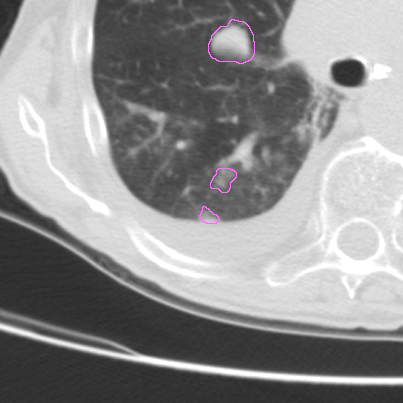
Chest CT, targeted axial image, lung window (level -500, width 1500 HU).
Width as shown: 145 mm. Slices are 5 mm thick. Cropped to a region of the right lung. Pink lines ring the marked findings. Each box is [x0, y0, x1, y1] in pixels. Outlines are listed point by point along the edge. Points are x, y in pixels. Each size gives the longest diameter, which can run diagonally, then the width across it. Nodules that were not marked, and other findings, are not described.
Findings: Three nodules are seen on this slice. (1) Lung nodule, 7 by 4 mm, in the right lung, abutting the pleura, within [201, 208, 217, 221]. (2) Lesion, 9 mm, in the right lung, outline 219,170 212,186 226,190 234,173 229,170. (3) 16 by 15 mm solid lung nodule in the right lung, surrounded by aerated lung, outline 232,21 227,28 221,28 213,36 210,51 219,59 242,61 249,58 252,53 251,35 244,24.
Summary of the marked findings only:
Three pulmonary nodules, the largest 16 mm on this slice.